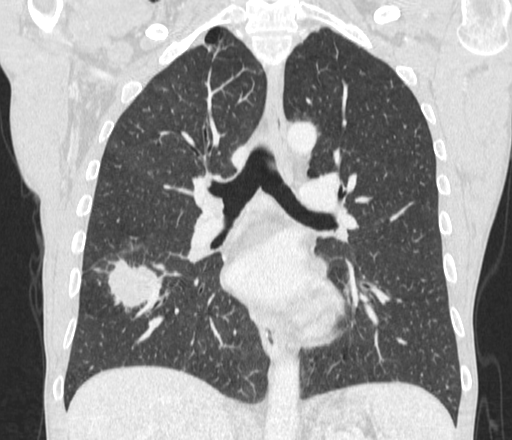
Chest CT with intravenous contrast, coronal reformatted image, lung window settings.
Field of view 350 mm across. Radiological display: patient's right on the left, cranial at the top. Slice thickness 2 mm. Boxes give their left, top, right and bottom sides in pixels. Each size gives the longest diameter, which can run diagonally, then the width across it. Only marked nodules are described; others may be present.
Findings: This plane shows a solid mass of about 39 by 32 mm in the right lung. Location on the image: left=107, top=259, right=159, bottom=309.
Conclusion: Right lung: solid mass, 39 mm.